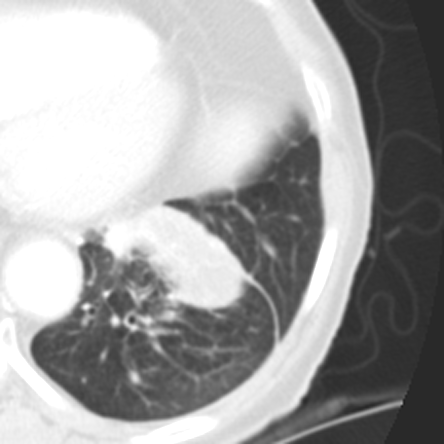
CT of the chest, enlarged transverse slice, lung window (level -550, width 1400 HU).
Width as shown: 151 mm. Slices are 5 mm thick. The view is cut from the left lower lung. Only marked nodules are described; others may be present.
- Findings: A solid mass is seen in the lower zone of the left lung; it measures about 52 by 30 mm on this slice.